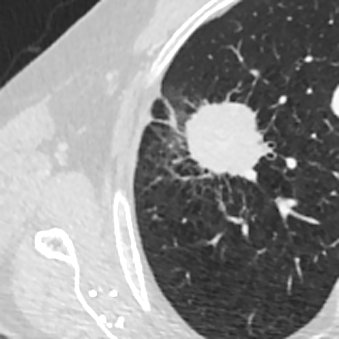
Chest CT, enlarged axial slice, lung window (level -500, width 1500 HU).
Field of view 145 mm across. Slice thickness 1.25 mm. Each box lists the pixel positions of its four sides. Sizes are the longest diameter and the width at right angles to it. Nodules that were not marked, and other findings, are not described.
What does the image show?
A solid mass is seen in the lung; it measures about 38 by 33 mm on this slice.
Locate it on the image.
It lies within left=186, top=102, right=270, bottom=179.